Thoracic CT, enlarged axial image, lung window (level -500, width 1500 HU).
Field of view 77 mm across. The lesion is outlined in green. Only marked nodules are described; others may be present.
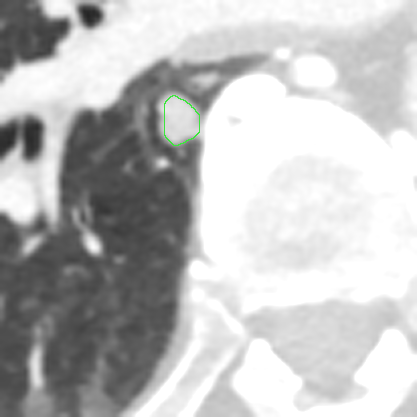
On this image: This slice shows an ovoid solid nodule of about 9 by 6 mm in the lung. It is of uniform soft-tissue density and hides the vessels within it.